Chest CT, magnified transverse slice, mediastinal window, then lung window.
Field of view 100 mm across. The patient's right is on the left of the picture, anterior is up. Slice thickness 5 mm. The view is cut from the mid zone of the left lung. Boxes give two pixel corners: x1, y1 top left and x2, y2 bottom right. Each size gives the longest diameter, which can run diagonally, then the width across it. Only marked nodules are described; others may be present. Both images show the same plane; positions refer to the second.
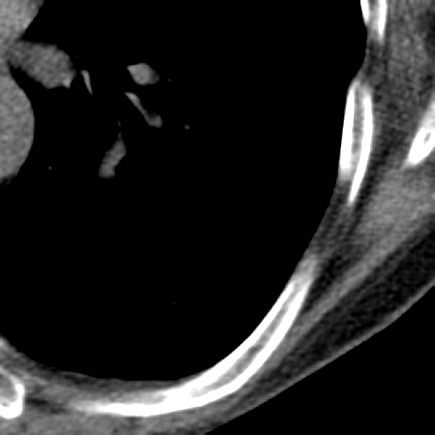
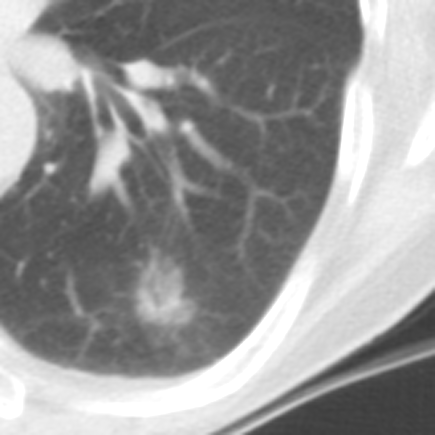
FINDINGS: This slice shows a lung nodule of about 19 by 14 mm in the left mid zone, close to the pleura. Location on the image: x1=135 y1=249 x2=198 y2=331.
Summary: Lung nodule in the left mid lung, 19 mm.